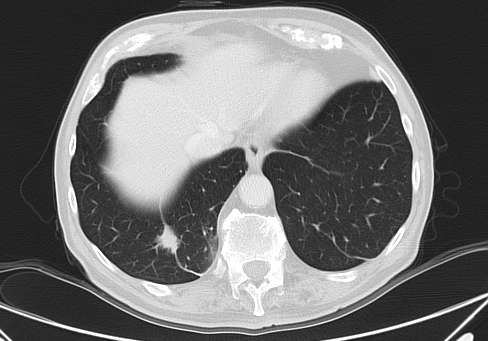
Thoracic CT, axial slice, lung window.
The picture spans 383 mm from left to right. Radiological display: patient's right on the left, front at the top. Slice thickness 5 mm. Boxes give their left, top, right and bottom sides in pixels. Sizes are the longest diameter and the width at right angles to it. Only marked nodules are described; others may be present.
{"findings": "There is a nodule in the right lower lung, posterior, surrounded by aerated lung, measuring about 26 x 15 mm.", "position": "It lies within left=158, top=223, right=177, bottom=255.", "impression": "26 mm nodule in the lower zone of the right lung."}